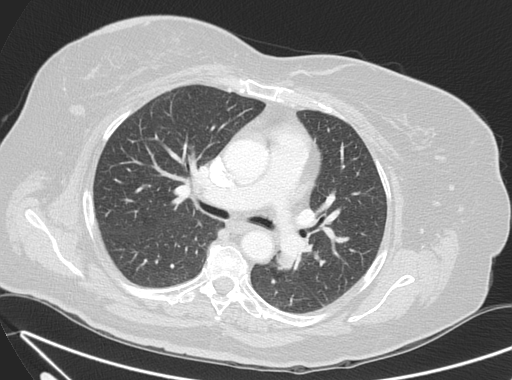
CT of the chest with intravenous contrast, axial image, lung window settings.
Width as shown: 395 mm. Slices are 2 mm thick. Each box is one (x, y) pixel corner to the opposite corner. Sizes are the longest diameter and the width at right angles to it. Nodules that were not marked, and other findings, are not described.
A solid lung nodule is seen in the left lung, posterior; it measures about 16 x 15 mm on this slice. Its bounding box is (276, 252) to (295, 270).